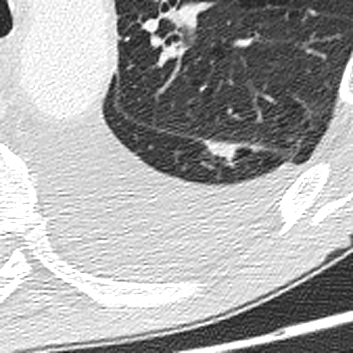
Thoracic CT, enlarged axial image, lung window settings.
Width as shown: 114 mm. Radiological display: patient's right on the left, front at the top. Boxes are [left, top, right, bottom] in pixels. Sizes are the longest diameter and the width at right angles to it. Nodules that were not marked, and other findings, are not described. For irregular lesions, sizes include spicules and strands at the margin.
On this image: This slice shows a solid nodule of about 1.9 x 0.7 cm in the lung, peripheral. It is dense throughout, with no ground-glass part. Location on the image: [204, 140, 263, 162].
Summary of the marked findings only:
Solid nodule in the lung, 1.9 cm.